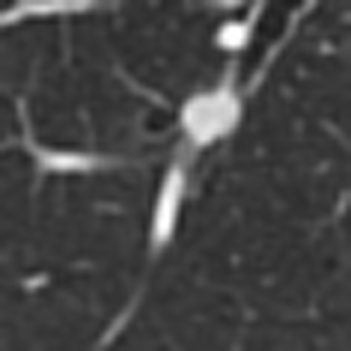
CT of the lungs, series of three enlarged axial images, cranial to caudal, lung window.
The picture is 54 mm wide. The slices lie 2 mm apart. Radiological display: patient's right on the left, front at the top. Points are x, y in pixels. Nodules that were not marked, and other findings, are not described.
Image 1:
This slice shows a solid nodule of about 10 x 8 mm in the lung, away from the chest wall.
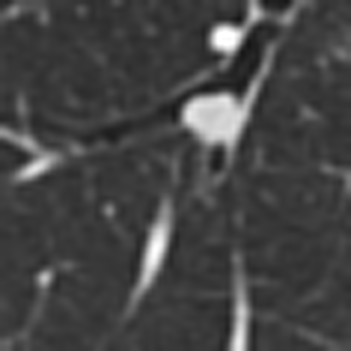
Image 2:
Solid nodule in the lung, surrounded by aerated lung, about 10 x 8 mm. It is of uniform soft-tissue density and hides the vessels within it. Location on the image: (219, 122).
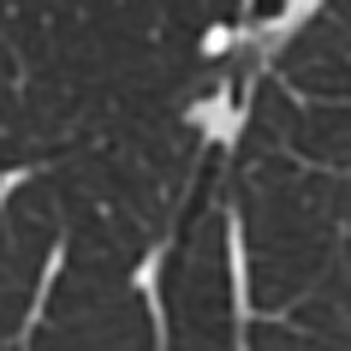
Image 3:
Ovoid solid nodule in the lung, surrounded by aerated lung, about 10 x 8 mm.
IMPRESSION: Solid nodule in the lung, up to 10 mm on these images.